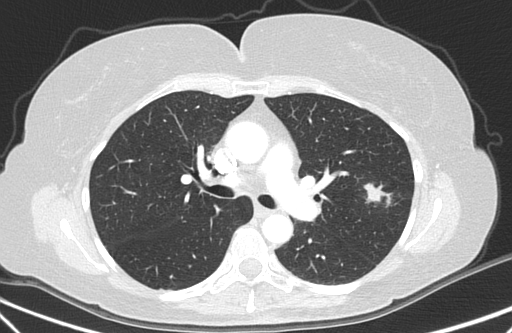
CT of the chest, contrast-enhanced, series of six axial images, cranial to caudal, lung window settings.
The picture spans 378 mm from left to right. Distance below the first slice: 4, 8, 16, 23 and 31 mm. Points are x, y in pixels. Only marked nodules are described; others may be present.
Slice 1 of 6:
There is a solid nodule in the left mid zone, surrounded by aerated lung, measuring about 1.8 x 1.6 cm. It is of uniform soft-tissue density and hides the vessels within it. Location on the image: (375, 195).
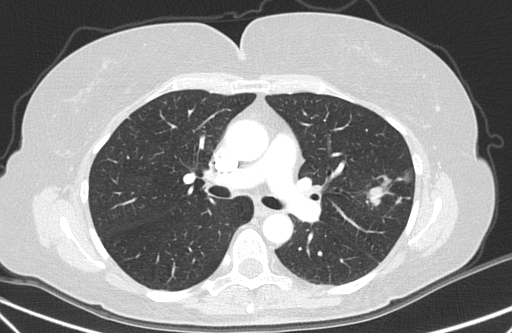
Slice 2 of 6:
This slice shows a solid nodule of about 1.4 x 1.0 cm in the mid zone of the left lung. Position: (376, 193).
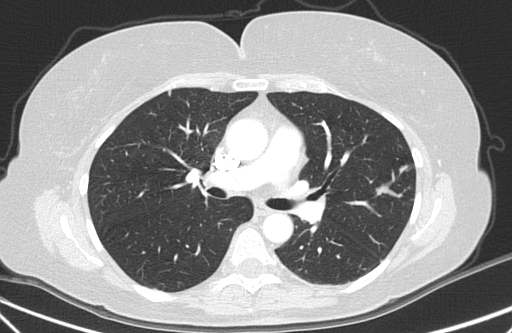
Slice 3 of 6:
There is a solid nodule in the mid zone of the left lung, measuring about 1.0 x 0.8 cm. This slice passes near its lower edge. Position: (384, 189).
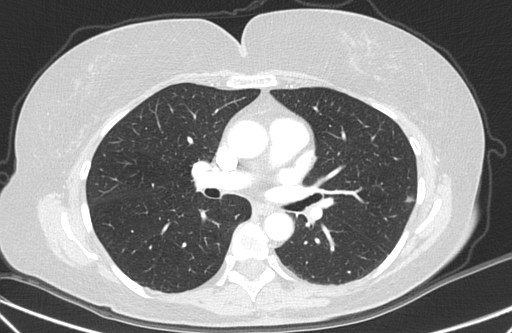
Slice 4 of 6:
This slice shows a solid nodule of about 0.7 x 0.5 cm in the left mid zone. It lies at (409, 199).
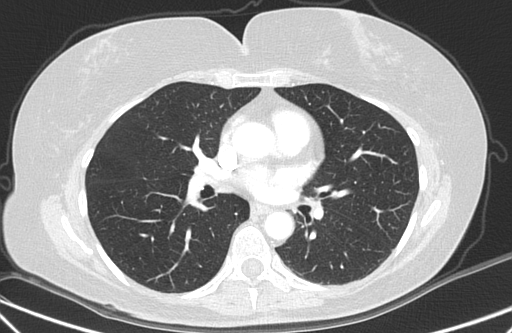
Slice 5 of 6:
No marked nodule on this slice.
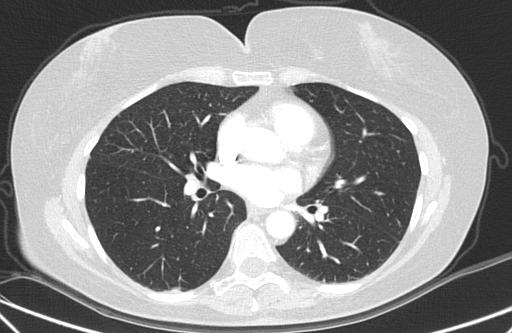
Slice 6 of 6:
No nodule is recorded at this level.
Conclusion: Two nodules are seen on these slices in the left lung.